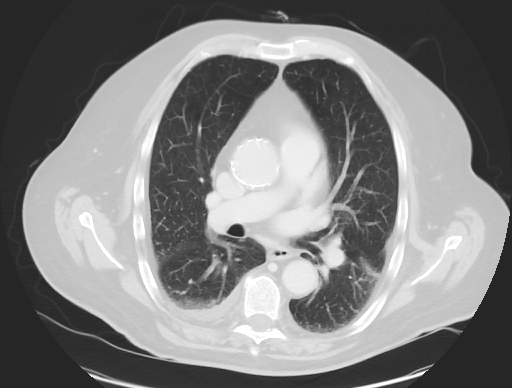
CT of the lungs with intravenous contrast, series of six axial images, cranial to caudal, lung window settings.
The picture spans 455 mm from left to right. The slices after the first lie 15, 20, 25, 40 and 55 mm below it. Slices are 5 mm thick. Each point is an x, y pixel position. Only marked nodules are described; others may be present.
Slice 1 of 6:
No marked nodule on this slice.
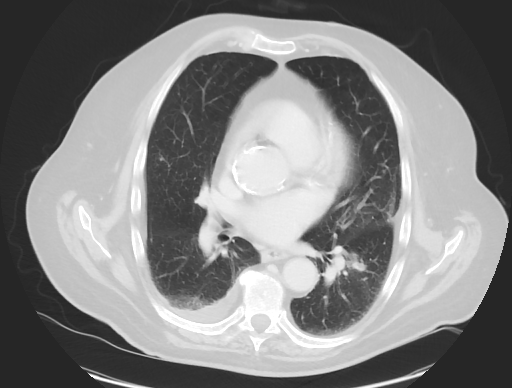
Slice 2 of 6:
This slice shows a solid mass of about 24 by 9 mm in the basal zone of the left lung. Position: (389, 204).
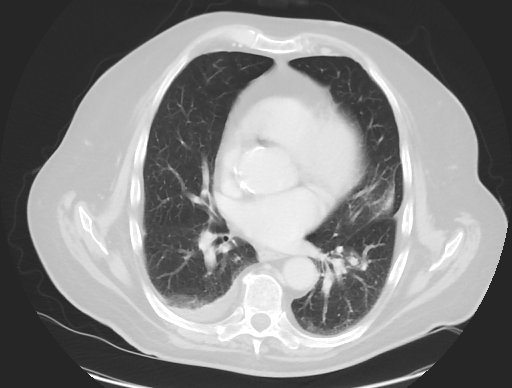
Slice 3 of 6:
This slice shows a solid mass of about 24 by 9 mm in the left basal zone. Location on the image: (389, 204).
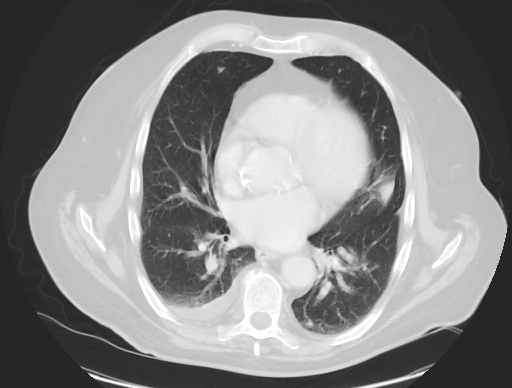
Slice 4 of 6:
This slice shows two pulmonary nodules. (1) 7 mm nodule in the basal zone of the right lung, anteriorly, at (220, 69). (2) 22 by 14 mm solid mass in the left basal lung, at (385, 192).
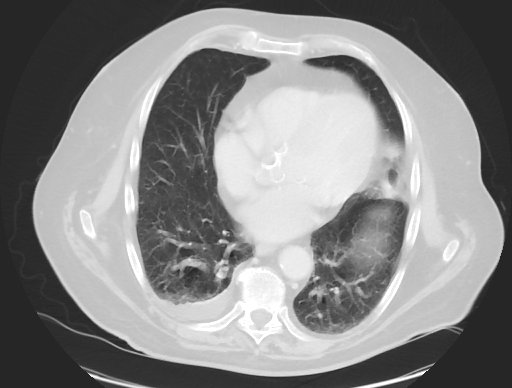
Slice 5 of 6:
There is a solid mass in the left basal lung, measuring about 21 by 19 mm. It lies at (396, 149).
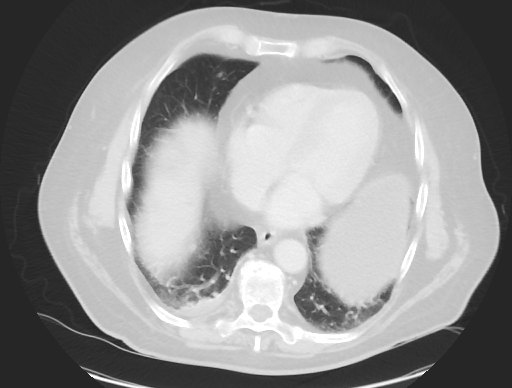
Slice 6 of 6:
No nodule is recorded at this level.
Summary: Two nodules are seen on these slices, one in each lung.